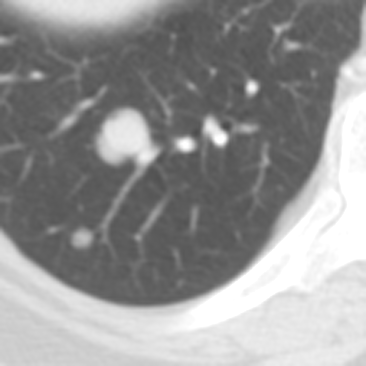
CT of the lungs, enlarged axial slice, lung window (level -600, width 1600 HU).
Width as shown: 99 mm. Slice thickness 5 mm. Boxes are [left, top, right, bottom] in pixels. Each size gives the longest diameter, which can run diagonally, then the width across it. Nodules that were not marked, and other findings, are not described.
Description: There are two pulmonary nodules on this slice. (1) 6 mm nodule, within [72, 228, 94, 247]. (2) 16 x 14 mm solid nodule, within [98, 107, 151, 163].
Conclusion: Two pulmonary nodules, the largest 16 mm on this slice.